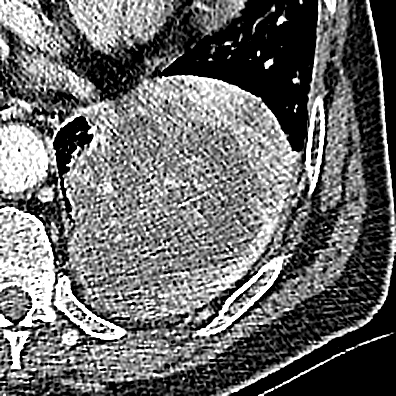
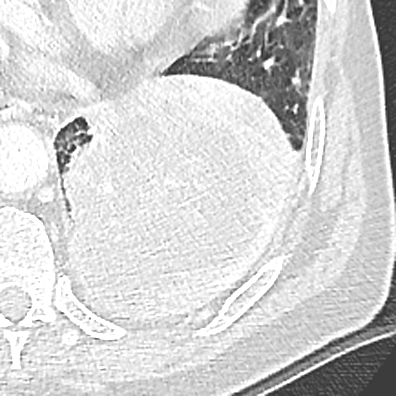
Thoracic CT, targeted transverse slice, mediastinal window, then lung window.
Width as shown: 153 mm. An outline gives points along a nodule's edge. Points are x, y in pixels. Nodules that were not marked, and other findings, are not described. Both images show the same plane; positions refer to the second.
Solid mass in the lung, about 10.2 x 8.6 cm. It is dense throughout, with no ground-glass part. It is of soft-tissue attenuation, about 70 HU. Its outline runs through (268, 104) (222, 80) (177, 77) (135, 86) (97, 108) (95, 137) (64, 179) (75, 220) (73, 263) (98, 305) (123, 317) (183, 313) (225, 291) (254, 264) (293, 186) (289, 143).